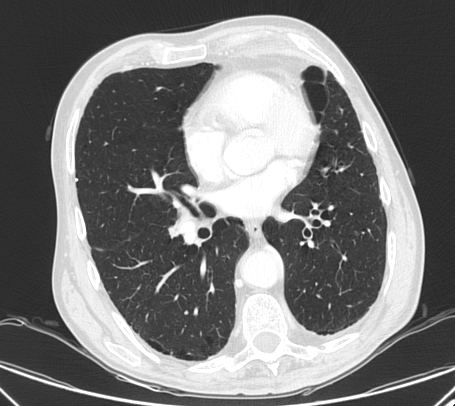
CT of the chest with intravenous contrast, axial slice, lung window settings.
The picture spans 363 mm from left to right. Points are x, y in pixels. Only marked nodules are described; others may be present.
Description: Two nodules are seen on this slice. (1) Solid nodule, 10 x 9 mm, in the mid zone of the right lung, against the mediastinum or hilum, at (174, 232). (2) 4 mm nodule in the right lung, posteriorly, away from the chest wall, at (186, 312).
IMPRESSION: Two pulmonary nodules in the right lung, the largest 10 mm on this slice.